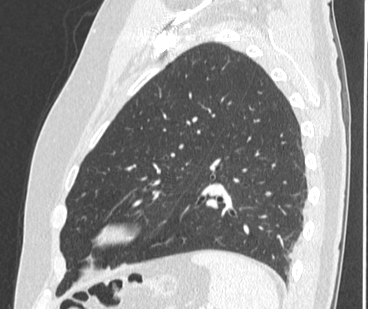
Thoracic CT, contrast-enhanced, sagittal reformat, lung window settings.
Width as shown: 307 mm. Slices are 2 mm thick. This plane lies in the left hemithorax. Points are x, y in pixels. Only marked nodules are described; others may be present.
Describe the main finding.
There is a solid pulmonary nodule in the left lower lobe, posterior, measuring about 0.4 x 0.3 cm.
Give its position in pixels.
Position: (290, 254).